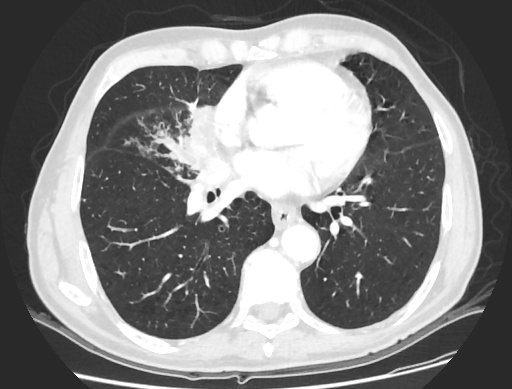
Chest CT, contrast-enhanced, axial image, lung window.
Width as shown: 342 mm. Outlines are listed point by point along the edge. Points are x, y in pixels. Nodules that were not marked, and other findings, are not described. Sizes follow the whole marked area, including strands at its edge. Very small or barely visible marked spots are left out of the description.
There is a group of merging nodules or irregular mass in the right lung, anteriorly, measuring about 54 by 41 mm. Its outline runs through 194,110 191,137 185,138 183,150 169,138 159,140 173,157 200,171 197,180 219,186 229,169 213,135 214,112.